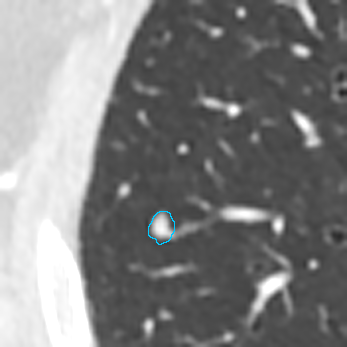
Chest CT, transverse slice, magnified, lung window settings.
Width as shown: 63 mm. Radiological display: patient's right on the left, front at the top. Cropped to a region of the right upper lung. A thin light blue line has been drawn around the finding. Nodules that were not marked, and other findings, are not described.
- Findings: There is a nodule in the right upper lung, measuring about 6 by 4 mm.